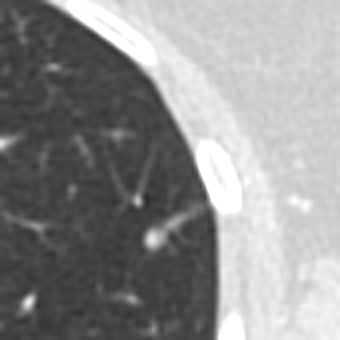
CT of the lungs, enlarged transverse slice, lung window (level -550, width 1400 HU).
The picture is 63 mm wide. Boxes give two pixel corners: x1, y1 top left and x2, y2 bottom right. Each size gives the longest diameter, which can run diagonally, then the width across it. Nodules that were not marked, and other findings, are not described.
A nodule is seen in the lung, subpleural; it measures about 4 mm on this slice. Position: x1=148 y1=232 x2=167 y2=251.